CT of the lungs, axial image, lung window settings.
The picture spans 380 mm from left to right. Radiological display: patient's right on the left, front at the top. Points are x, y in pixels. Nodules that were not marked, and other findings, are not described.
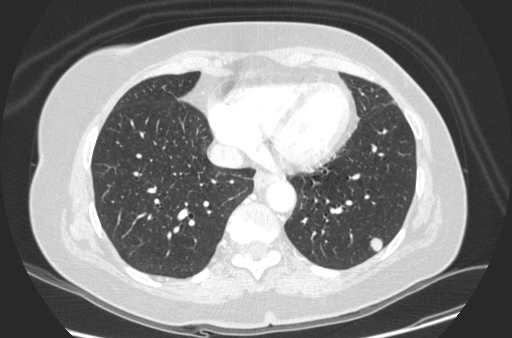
FINDINGS: A solid nodule is seen in the left lower lobe, posterior, in contact with the chest wall pleura; it measures about 1.0 x 1.0 cm on this slice. It is of uniform soft-tissue density and hides the vessels within it. Location on the image: (377, 244).